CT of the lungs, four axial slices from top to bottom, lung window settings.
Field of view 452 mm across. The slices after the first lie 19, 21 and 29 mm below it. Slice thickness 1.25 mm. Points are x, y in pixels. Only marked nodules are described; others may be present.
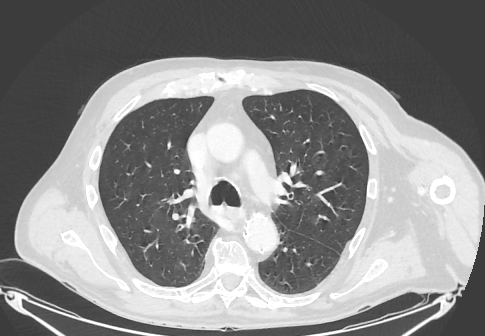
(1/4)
No nodule is marked on this slice.
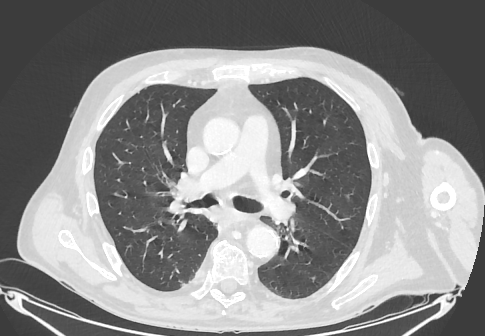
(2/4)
Solid lung nodule in the right mid zone, posterior, about 5 by 3 mm. It is larger on the slices below. It lies at (183, 284).
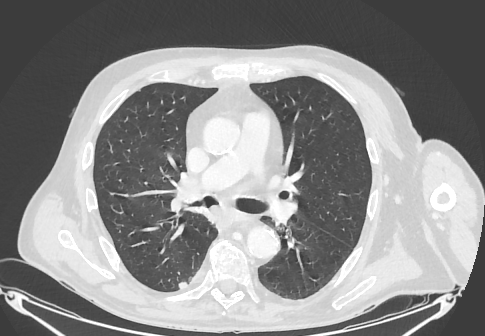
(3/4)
The lung nodule measures about 10 by 6 mm here. It is of uniform soft-tissue density and hides the vessels within it. Location on the image: (182, 285).
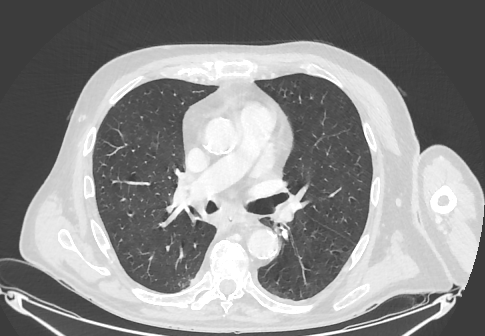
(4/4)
The lung nodule measures about 4 mm here. This slice passes near its lower edge. Position: (183, 285).
Summary: Solid lung nodule in the mid zone of the right lung, up to 10 mm on these images.